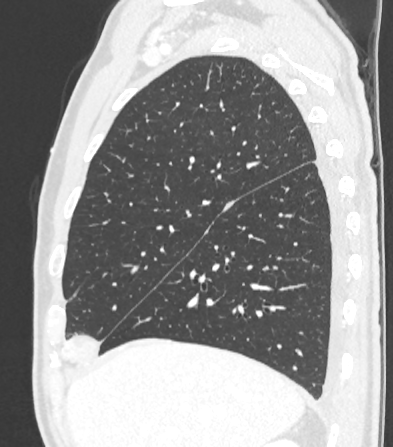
CT of the lungs, sagittal reconstruction, lung window (level -600, width 1500 HU).
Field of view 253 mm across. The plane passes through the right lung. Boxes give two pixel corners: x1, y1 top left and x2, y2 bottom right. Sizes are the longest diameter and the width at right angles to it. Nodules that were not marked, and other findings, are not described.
FINDINGS: There is a solid lung nodule in the right lower zone, anterior, measuring about 25 x 20 mm. It is of uniform soft-tissue density and hides the vessels within it. Location on the image: x1=62 y1=335 x2=98 y2=364.